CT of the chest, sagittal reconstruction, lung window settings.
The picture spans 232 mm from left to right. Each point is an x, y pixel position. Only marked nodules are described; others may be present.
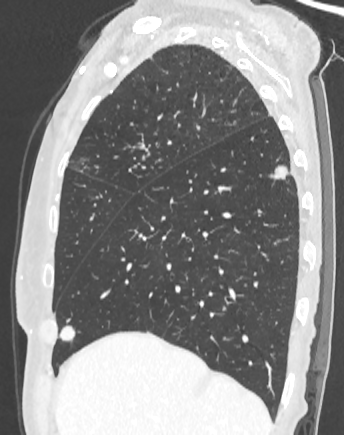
On this image: Two nodules are seen on this plane. (1) 12 by 10 mm solid nodule, anterior, at (68, 333). (2) 11 by 10 mm solid nodule, posteriorly, at (281, 173).
Impression: Multiple pulmonary nodules, up to 12 mm here.